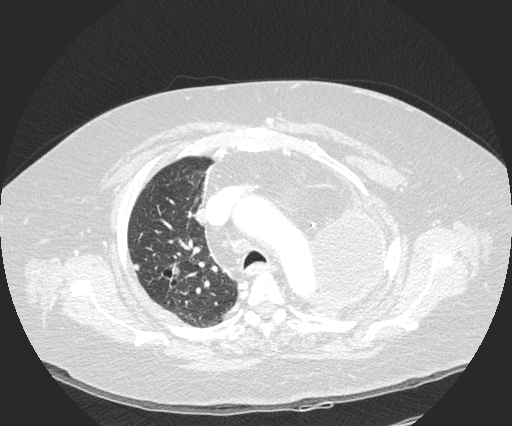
Thoracic CT, whole-chest slice followed by magnified views.
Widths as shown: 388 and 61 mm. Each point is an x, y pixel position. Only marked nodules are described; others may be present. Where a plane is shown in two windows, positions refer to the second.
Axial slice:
There are two pulmonary nodules on this slice. (1) Nodule, 6 by 4 mm, in the right lung, abutting the pleura, at (136, 266). (2) 13 by 9 mm solid nodule, at (200, 217).
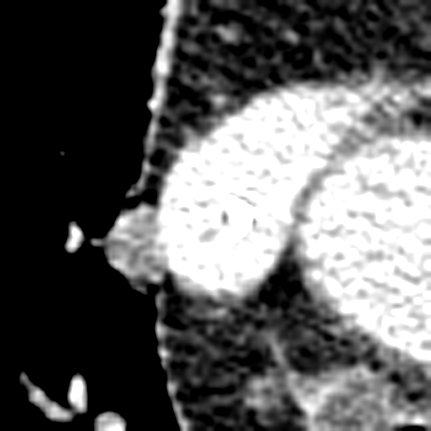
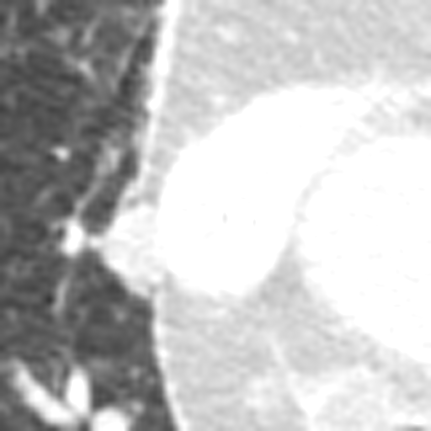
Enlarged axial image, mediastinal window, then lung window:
Solid nodule in the lung, about 13 by 9 mm.
Conclusion: Two nodules are seen on these slices.